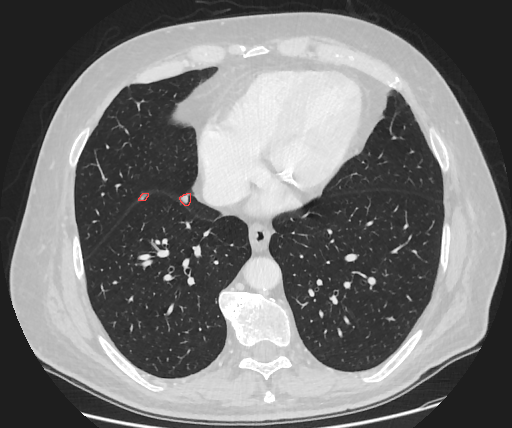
Chest CT with intravenous contrast, axial slice at the level of the lower lung zones, lung window.
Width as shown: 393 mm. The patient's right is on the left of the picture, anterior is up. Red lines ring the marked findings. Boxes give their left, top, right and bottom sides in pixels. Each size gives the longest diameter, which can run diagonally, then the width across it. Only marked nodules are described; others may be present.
FINDINGS: There are two pulmonary nodules on this slice. (1) Solid pulmonary nodule, 0.7 x 0.4 cm, in the right lower zone, within left=139, top=194, right=147, bottom=199. (2) Pulmonary nodule, 0.8 x 0.7 cm, in the right lower lung, within left=180, top=194, right=189, bottom=204.
IMPRESSION: Two pulmonary nodules in the right lung, the largest 0.8 cm on this slice.